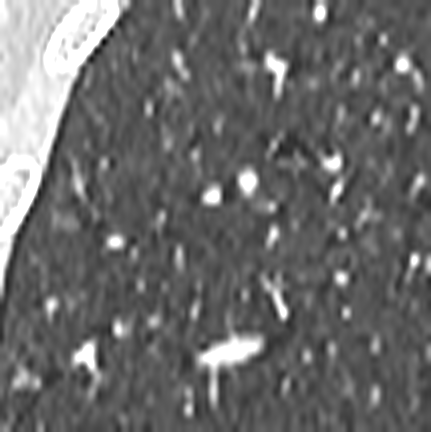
CT of the lungs, magnified coronal reconstruction, lung window settings.
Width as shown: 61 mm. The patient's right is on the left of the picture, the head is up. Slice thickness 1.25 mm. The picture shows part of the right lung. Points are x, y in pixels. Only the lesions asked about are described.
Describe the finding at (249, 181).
Pulmonary nodule in the right lung, about 0.4 x 0.3 cm.